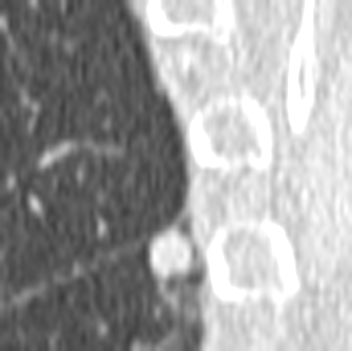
CT of the lungs, magnified sagittal reformat, lung window.
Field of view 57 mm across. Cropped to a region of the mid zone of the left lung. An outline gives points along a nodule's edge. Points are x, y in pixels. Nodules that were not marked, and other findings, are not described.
Findings: Solid lung nodule in the mid zone of the left lung, about 8 mm. Its outline runs through (167, 228) (153, 241) (153, 269) (158, 276) (184, 276) (194, 267) (191, 238).
Summary: Left mid lung: solid lung nodule, mean diameter 8 mm.